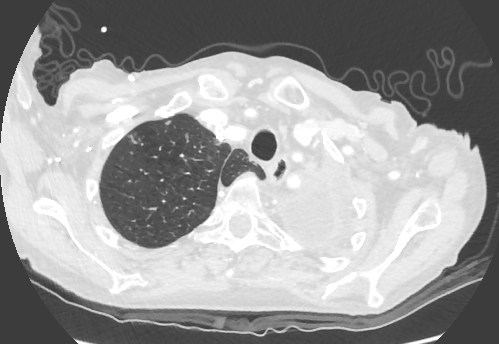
Thoracic CT with intravenous contrast, series of four axial images, cranial to caudal, lung window (level -600, width 1600 HU).
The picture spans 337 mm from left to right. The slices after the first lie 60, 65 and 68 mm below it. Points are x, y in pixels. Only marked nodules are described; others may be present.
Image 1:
There is a nodule in the right lung, anterior, measuring about 4 by 2 mm. It is larger on the slices above. Position: (169, 122).
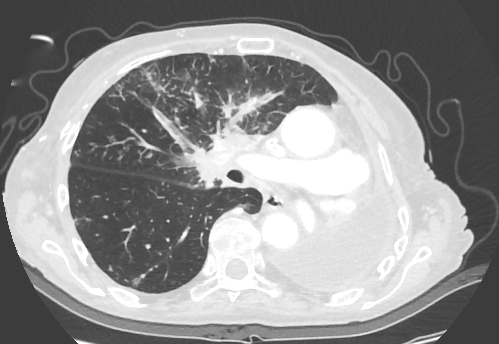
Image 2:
A solid nodule is seen in the right lung, posteriorly; it measures about 6 by 4 mm on this slice. It is larger on the slices below. Position: (136, 282).
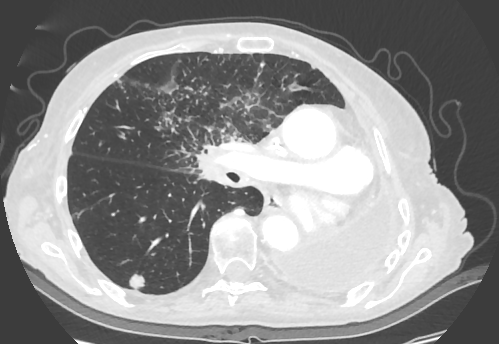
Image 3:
A solid nodule is seen in the right lung, posteriorly, in contact with the chest wall pleura; it measures about 11 by 10 mm on this slice. It is dense throughout, with no ground-glass part. Position: (137, 281).
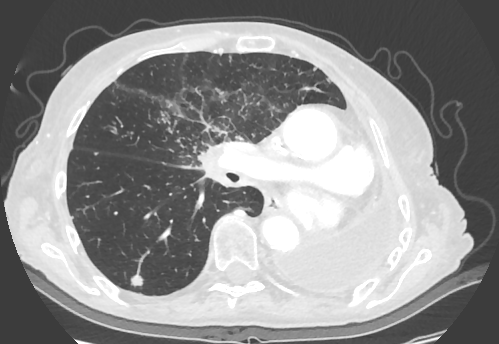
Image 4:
A solid nodule is seen in the right lung, posteriorly; it measures about 9 mm on this slice. It lies at (137, 281).
Summary: These slices show two nodules in the right lung.